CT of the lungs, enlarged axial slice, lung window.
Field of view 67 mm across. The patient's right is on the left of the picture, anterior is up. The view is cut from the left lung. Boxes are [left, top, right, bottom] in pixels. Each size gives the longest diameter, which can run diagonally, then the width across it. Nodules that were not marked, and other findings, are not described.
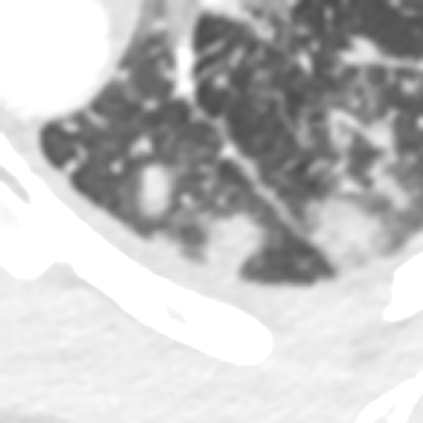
Five nodules are seen on this slice. (1) 8 x 6 mm lesion in the left lung, within [138, 166, 172, 216]. (2) 6 x 2 mm lesion in the left lung, within [152, 233, 183, 256]. (3) 11 x 10 mm lesion in the left lung, within [206, 217, 268, 276]. (4) 13 x 11 mm lesion in the left lung, within [310, 198, 386, 272]. (5) Pulmonary nodule, 5 mm, in the left lung, within [368, 119, 390, 153].